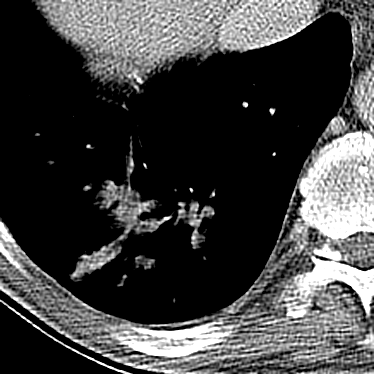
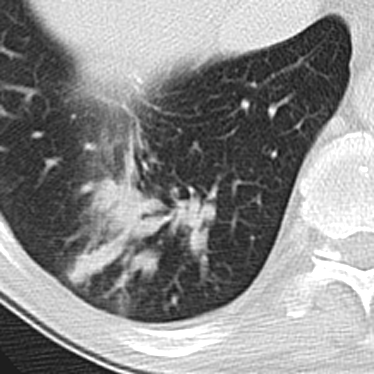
Chest CT, axial slice, magnified, mediastinal window, then lung window.
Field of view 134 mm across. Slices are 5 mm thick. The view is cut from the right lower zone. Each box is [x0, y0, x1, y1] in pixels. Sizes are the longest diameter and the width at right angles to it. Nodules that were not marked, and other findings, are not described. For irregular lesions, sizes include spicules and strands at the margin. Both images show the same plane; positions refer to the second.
FINDINGS: A lesion is seen in the lower zone of the right lung; it measures about 65 x 47 mm on this slice. Its bounding box is [62, 175, 219, 298].
IMPRESSION: Lesion in the right lower lung, 65 mm.